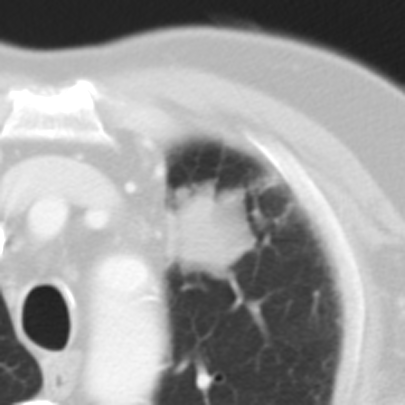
CT of the chest, series of five magnified axial images, cranial to caudal, lung window.
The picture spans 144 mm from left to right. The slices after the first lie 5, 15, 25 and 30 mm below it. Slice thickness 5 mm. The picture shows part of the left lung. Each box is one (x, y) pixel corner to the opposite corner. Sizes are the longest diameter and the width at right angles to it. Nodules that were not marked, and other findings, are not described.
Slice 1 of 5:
There is a solid lung mass in the left lung, measuring about 3.6 x 3.5 cm. Position: (172, 181) to (254, 270).
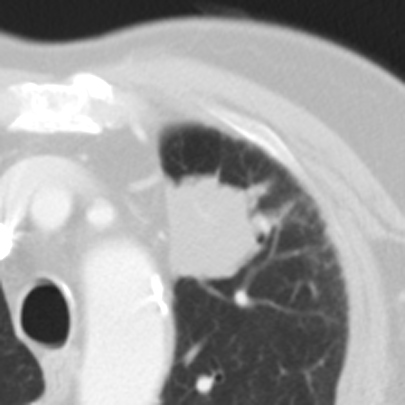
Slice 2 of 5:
The lung mass measures about 4.9 x 4.6 cm here. Position: (163, 175) to (288, 283).
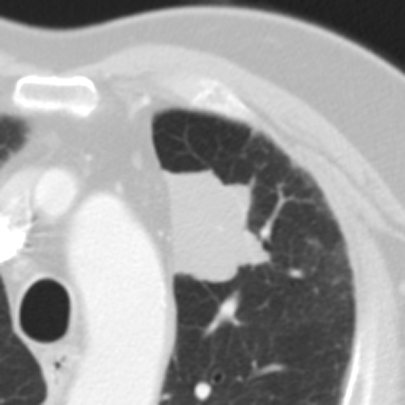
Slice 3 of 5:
The lung mass measures about 4.9 x 3.9 cm here. Location on the image: (163, 175) to (270, 281).
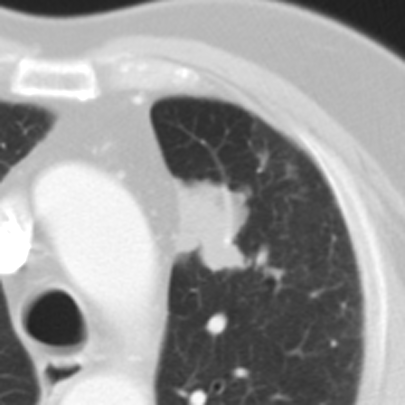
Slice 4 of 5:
At this level it is about 4.1 x 3.2 cm. It lies within (175, 179) to (252, 272).
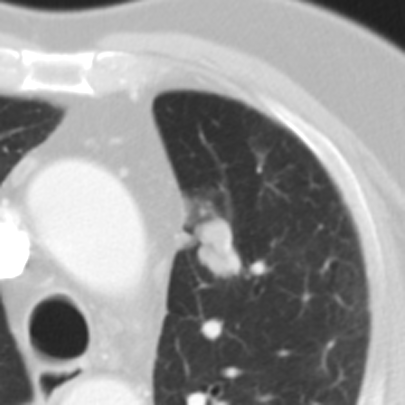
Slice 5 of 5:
It measures about 2.5 x 2.1 cm on this slice. Its bounding box is (179, 222) to (245, 279).
Impression: Solid lung mass in the left lung, up to 4.9 cm on these images.